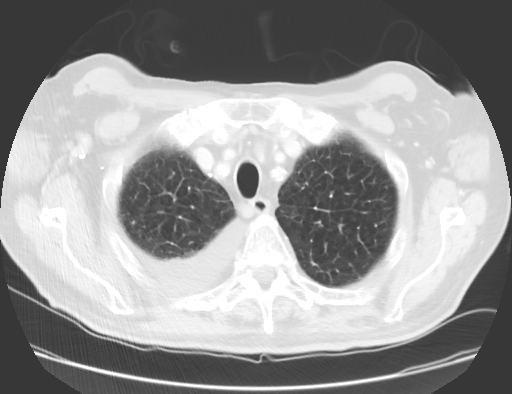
Chest CT, five axial slices from top to bottom, lung window.
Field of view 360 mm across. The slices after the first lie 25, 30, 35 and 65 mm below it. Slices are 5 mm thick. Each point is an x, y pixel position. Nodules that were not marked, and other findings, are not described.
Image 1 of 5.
No marked nodule on this slice.
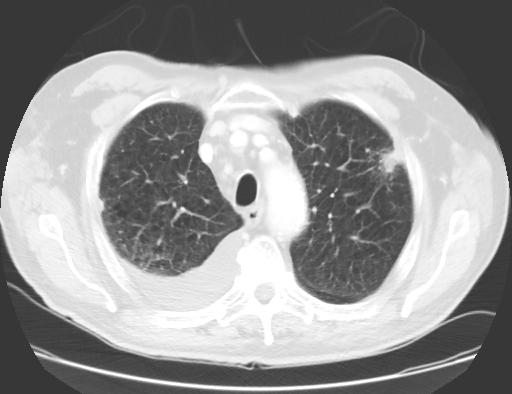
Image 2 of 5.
There is a solid mass in the left upper lobe, measuring about 1.8 x 1.6 cm. Position: (390, 161).
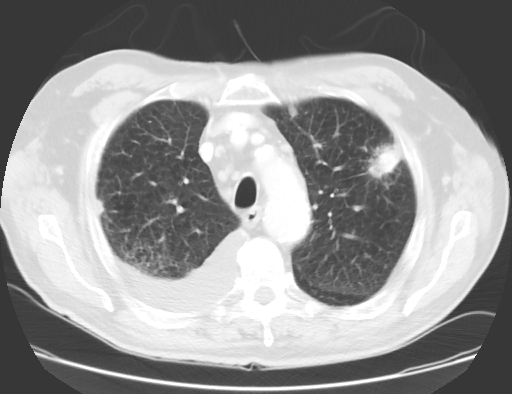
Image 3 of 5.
About 3.1 x 2.3 cm here. It is of uniform soft-tissue density and hides the vessels within it. It lies at (385, 158).
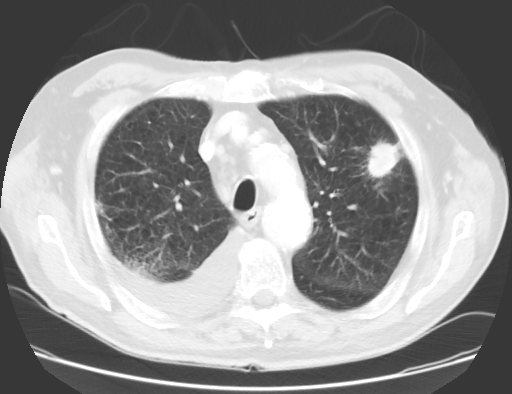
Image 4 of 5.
At this level it is about 3.1 x 2.3 cm. This is its widest level. Location on the image: (383, 158).
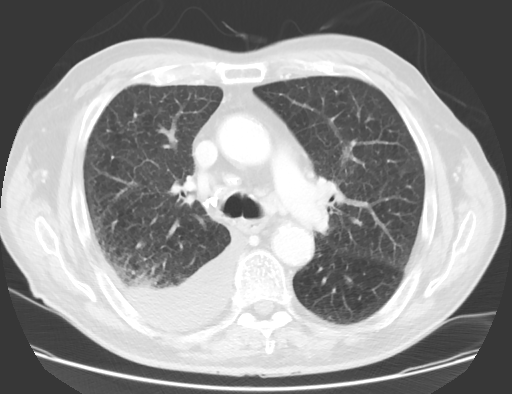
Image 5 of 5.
No nodule is marked on this slice.
Impression: Solid mass in the left upper lobe, up to 3.1 cm on these images.